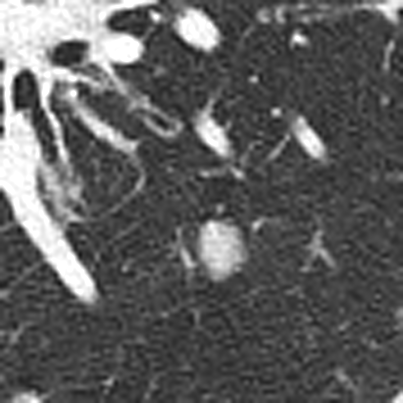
CT of the chest, series of four enlarged axial images, cranial to caudal, lung window (level -550, width 1400 HU).
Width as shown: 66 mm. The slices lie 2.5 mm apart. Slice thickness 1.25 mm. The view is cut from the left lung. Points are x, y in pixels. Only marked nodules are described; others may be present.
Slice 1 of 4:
A solid pulmonary nodule is seen in the left lung; it measures about 11 by 9 mm on this slice.
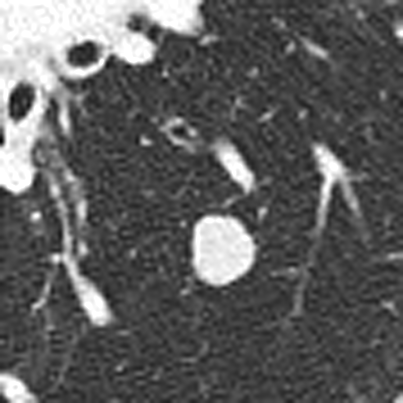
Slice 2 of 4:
About 12 by 12 mm here. It is dense throughout, with no ground-glass part.
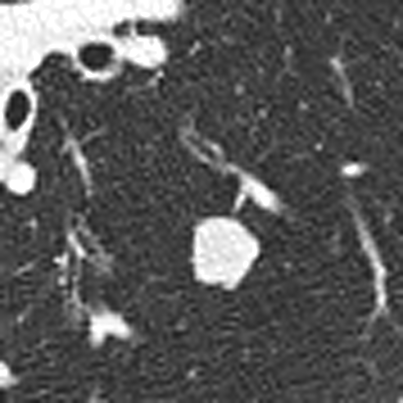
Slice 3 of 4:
It measures about 14 by 12 mm on this slice.
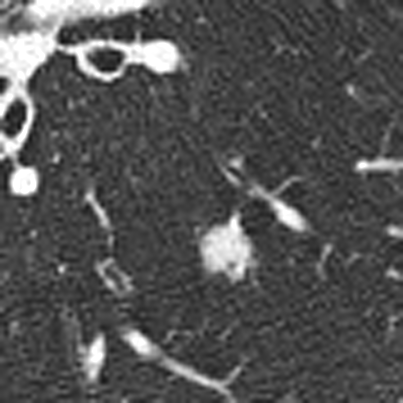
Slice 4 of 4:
At this level it is about 10 by 9 mm. Location on the image: (230, 250).
Summary: Solid pulmonary nodule in the left lung. It measures 14 by 12 mm on its widest slice and 11 mm from top to bottom, volume about 870 mm³.